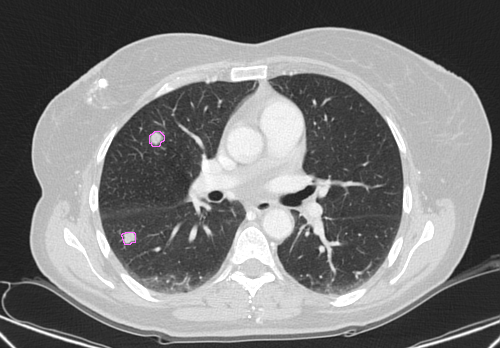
Thoracic CT with intravenous contrast, axial slice at the level of the middle lung zones, lung window.
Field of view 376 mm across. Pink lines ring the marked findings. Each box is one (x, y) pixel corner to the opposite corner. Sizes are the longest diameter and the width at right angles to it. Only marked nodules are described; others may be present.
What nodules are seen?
Two nodules are seen on this slice. (1) Solid nodule, 1.0 x 1.0 cm, in the right mid zone, posteriorly, peripheral, within (122, 233) to (134, 243). (2) Solid nodule, 1.1 x 1.0 cm, in the right mid lung, anterior, within (150, 132) to (163, 145).